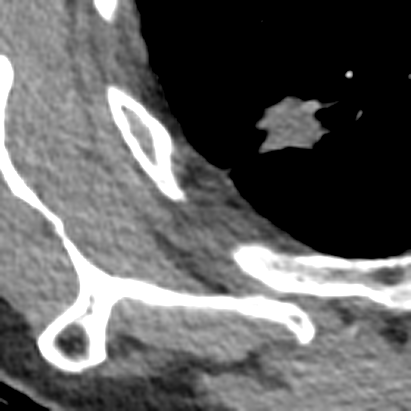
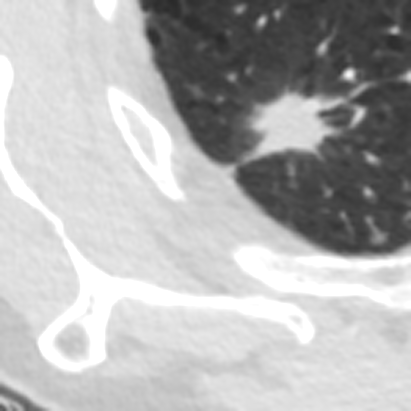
CT of the lungs, magnified axial image, shown in a soft-tissue window and a lung window.
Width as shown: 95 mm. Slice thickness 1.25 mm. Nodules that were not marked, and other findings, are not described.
On this image: There is an irregular solid nodule in the lung, subpleural, measuring about 18 x 14 mm. It is of uniform soft-tissue density and hides the vessels within it. It is of soft-tissue attenuation, about 30 HU.
Summary: 18 mm solid nodule in the lung.